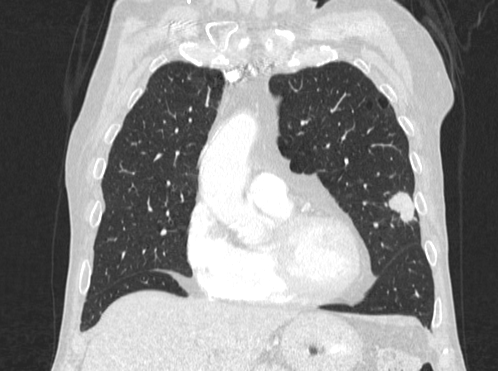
CT of the chest with intravenous contrast, coronal reformatted image, lung window (level -500, width 1500 HU).
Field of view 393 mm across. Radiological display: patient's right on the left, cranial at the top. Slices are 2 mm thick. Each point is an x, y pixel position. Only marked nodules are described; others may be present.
Description: A solid nodule is seen in the mid zone of the left lung; it measures about 23 x 18 mm on this plane. It is dense throughout, with no ground-glass part. Position: (401, 202).
Conclusion: 23 mm solid nodule in the mid zone of the left lung.